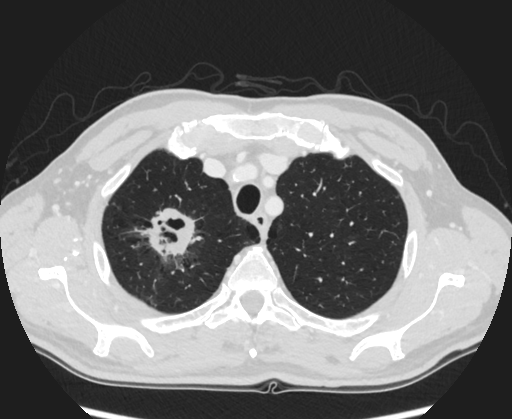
CT of the lungs with intravenous contrast, axial slice, lung window settings.
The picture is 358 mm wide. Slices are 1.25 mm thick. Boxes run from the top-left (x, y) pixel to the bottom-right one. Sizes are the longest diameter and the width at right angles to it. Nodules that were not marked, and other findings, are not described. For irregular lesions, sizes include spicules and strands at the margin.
Findings: This slice shows a mass of about 3.6 x 3.3 cm in the right upper lobe. It is larger on the slices above. Its bounding box is (144, 209) to (193, 254).